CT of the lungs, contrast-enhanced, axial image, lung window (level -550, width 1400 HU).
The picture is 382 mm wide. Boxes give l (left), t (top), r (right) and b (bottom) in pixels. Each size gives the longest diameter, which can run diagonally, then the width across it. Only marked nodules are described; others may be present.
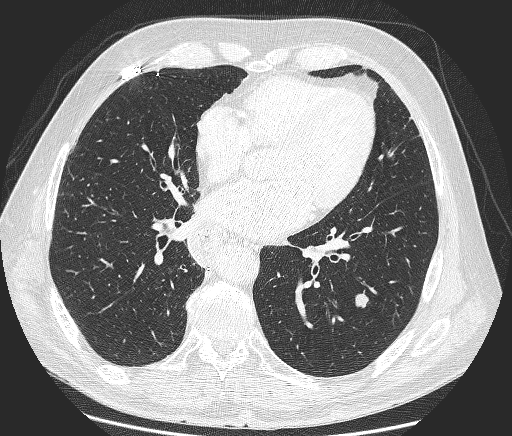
- Findings: A solid nodule is seen in the left lung, posterior, away from the chest wall; it measures about 11 x 11 mm on this slice.
- Appearance: It is of uniform soft-tissue density and hides the vessels within it.
- Position: l=356, t=294, r=369, b=308.